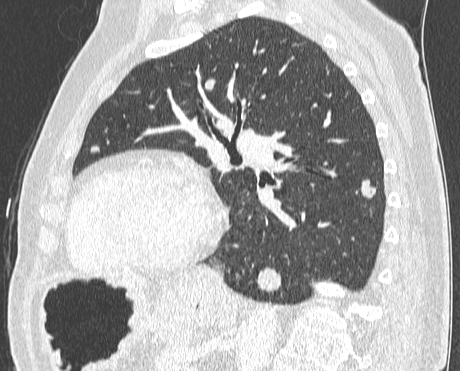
CT of the chest with intravenous contrast, sagittal reconstruction, lung window settings.
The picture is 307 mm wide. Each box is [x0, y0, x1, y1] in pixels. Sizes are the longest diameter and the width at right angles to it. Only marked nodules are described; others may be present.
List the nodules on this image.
This plane shows four pulmonary nodules. (1) Nodule, 7 mm, anteriorly, within [91, 145, 100, 152]. (2) Nodule, 10 by 7 mm, in the upper zone, within [205, 78, 216, 90]. (3) Solid nodule, 18 by 17 mm, in the lower lobe, within [258, 268, 281, 291]. (4) 14 by 10 mm solid nodule, posterior, within [362, 180, 376, 198].